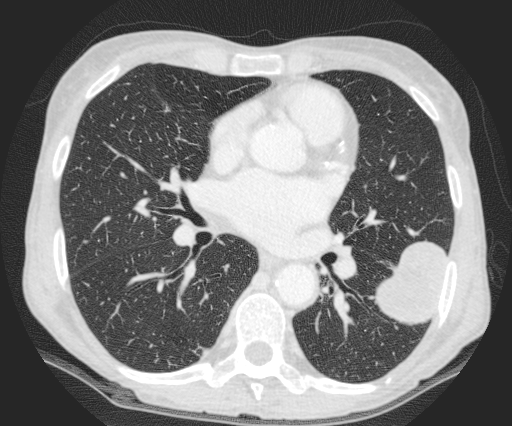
Chest CT with intravenous contrast, transverse slice, lung window (level -500, width 1500 HU).
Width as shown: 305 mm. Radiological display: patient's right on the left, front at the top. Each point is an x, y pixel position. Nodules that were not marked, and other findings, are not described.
A solid mass is seen in the left mid lung, abutting the pleura; it measures about 5.3 x 4.2 cm on this slice. It lies at (411, 298).